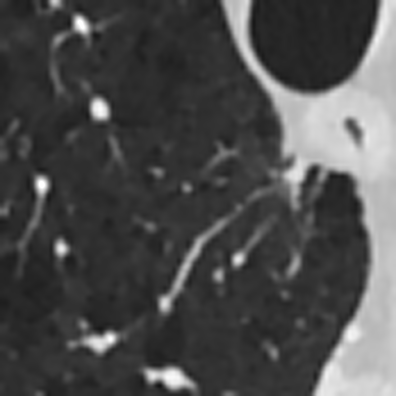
CT of the chest, four magnified axial slices from top to bottom, lung window settings.
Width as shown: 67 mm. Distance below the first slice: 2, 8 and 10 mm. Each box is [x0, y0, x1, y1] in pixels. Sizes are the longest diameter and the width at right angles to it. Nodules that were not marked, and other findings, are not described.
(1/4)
There is a solid pulmonary nodule, measuring about 4 mm. It is larger on the slices below. It lies within [287, 161, 308, 186].
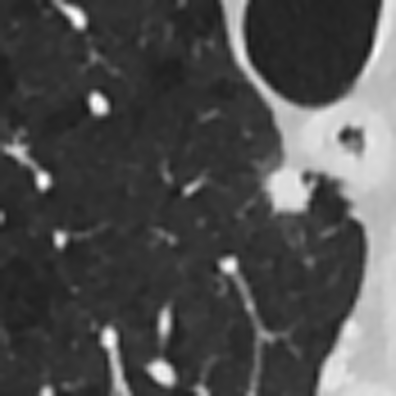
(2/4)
There is a solid pulmonary nodule, measuring about 9 mm. It lies within [264, 168, 313, 213].
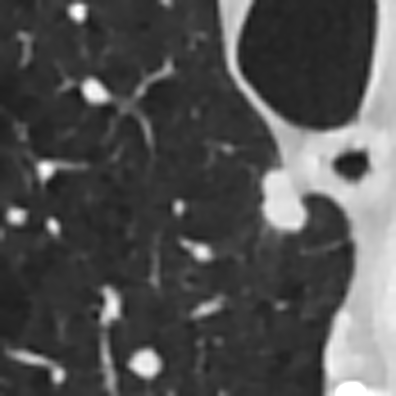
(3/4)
A solid pulmonary nodule is seen; it measures about 12 by 8 mm on this slice. It lies within [264, 169, 313, 236].
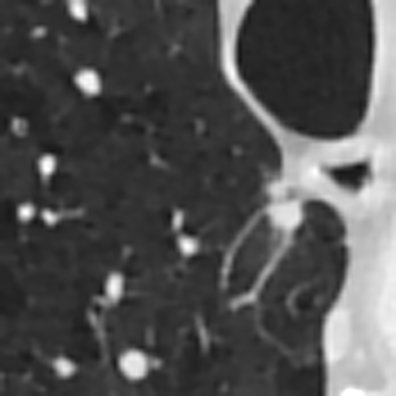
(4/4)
Solid pulmonary nodule, about 8 mm. Its bounding box is [264, 196, 304, 236].
Conclusion: Solid pulmonary nodule. It measures 12 by 8 mm on its widest slice and 11 mm from top to bottom, volume about 580 mm³.